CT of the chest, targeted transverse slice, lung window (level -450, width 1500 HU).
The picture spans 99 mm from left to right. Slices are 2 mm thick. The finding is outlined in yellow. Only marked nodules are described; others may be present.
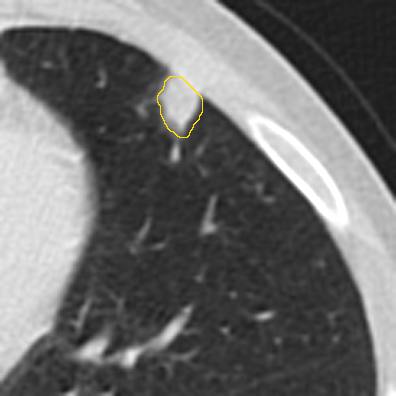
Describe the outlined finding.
This slice shows an oval solid nodule of about 15 by 10 mm in the lung, in contact with the chest wall pleura.
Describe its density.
It is of uniform soft-tissue density and hides the vessels within it.